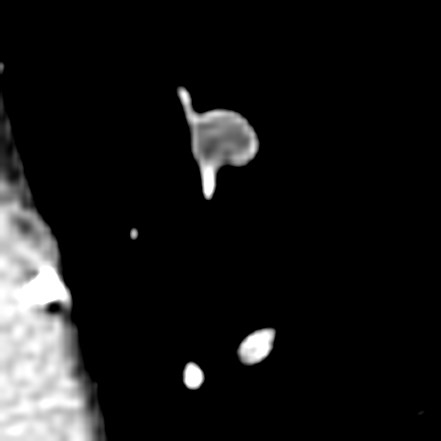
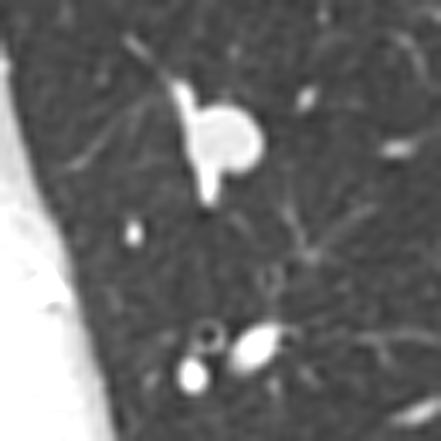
CT of the chest, multiplanar views of a lung nodule.
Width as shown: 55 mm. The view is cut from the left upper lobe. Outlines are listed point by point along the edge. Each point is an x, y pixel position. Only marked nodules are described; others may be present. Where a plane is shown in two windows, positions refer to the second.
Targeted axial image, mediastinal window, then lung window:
This slice shows a solid lung nodule of about 9 mm in the left upper lobe, away from the chest wall. Outline: (212, 110) (191, 138) (192, 161) (248, 174) (264, 147) (255, 123) (233, 109).
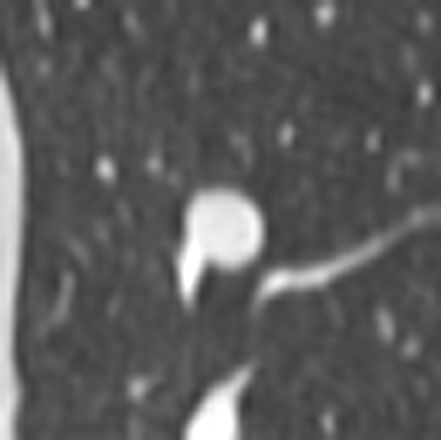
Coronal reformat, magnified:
A solid lung nodule is seen in the left upper lobe; it measures about 11 x 9 mm on this plane. Its edge follows (216, 184) (199, 195) (191, 233) (221, 270) (237, 271) (261, 254) (263, 215) (253, 193).
Impression: Solid lung nodule in the left upper lobe. It has a volume of about 470 mm³ and a craniocaudal extent of 11 mm.